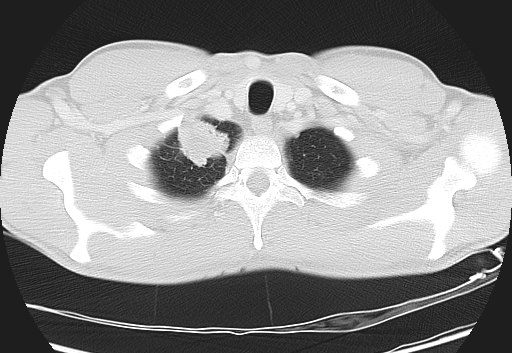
Thoracic CT, transverse slice, lung window.
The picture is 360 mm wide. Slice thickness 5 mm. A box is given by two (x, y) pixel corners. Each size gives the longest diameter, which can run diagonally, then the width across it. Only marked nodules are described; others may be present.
Solid lung mass in the apical zone of the right lung, about 3.8 x 3.1 cm. It lies within (178, 119)-(230, 166). A lung mass over 3 cm is treated as cancer until proven otherwise and usually needs PET/CT and tissue sampling.